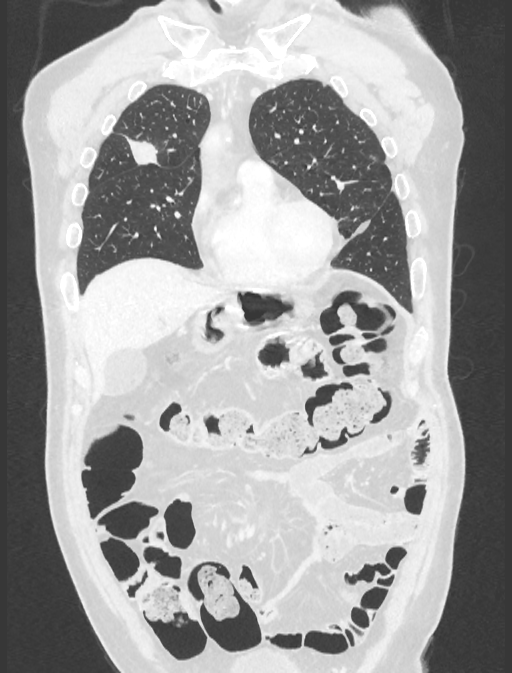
CT of the chest with intravenous contrast, coronal reformatted image, lung window (level -600, width 1500 HU).
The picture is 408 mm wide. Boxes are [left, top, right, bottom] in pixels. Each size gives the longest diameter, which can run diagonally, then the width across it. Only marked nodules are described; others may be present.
There is a solid mass in the right lung, measuring about 30 by 20 mm. Location on the image: [128, 140, 157, 165].